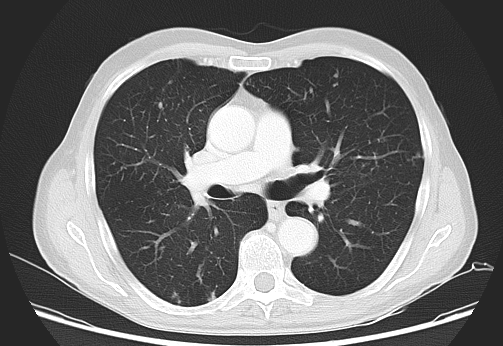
CT of the lungs, axial image, lung window.
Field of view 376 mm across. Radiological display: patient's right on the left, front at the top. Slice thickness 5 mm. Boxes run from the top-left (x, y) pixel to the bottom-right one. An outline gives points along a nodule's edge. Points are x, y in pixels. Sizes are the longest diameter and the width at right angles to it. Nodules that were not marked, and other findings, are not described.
Findings: At least eight nodules are seen on this slice. (1) 0.9 x 0.3 cm cluster of touching nodules or irregular nodule in the mid zone of the right lung, anteriorly, surrounded by aerated lung, at (160, 104). (2) 0.4 x 0.3 cm nodule in the right mid lung, anterior, away from the chest wall, at (170, 83). (3) 0.6 x 0.4 cm cluster of touching nodules or irregular nodule in the right mid lung, posteriorly, outline 174,293 171,297 172,299 177,295 178,303 179,303 179,298 176,293. (4) 0.9 x 0.5 cm irregular nodule or cluster of touching nodules in the mid zone of the right lung, posterior, within (207, 291) to (216, 301). (5) Nodule, 0.4 x 0.3 cm, in the left mid zone, anterior, surrounded by aerated lung, at (311, 89). (6) Nodule, 0.5 x 0.3 cm, in the left mid zone, anterior, surrounded by aerated lung, within (333, 83) to (339, 86). (7) Nodule, 0.4 x 0.3 cm, in the left mid lung, peripheral, at (407, 160). (8) Irregular nodule or cluster of touching nodules, 0.8 x 0.6 cm, in the left mid lung, against the costal pleura, within (413, 152) to (423, 159).
Summary: Multiple pulmonary nodules in both lungs, up to 0.9 cm here.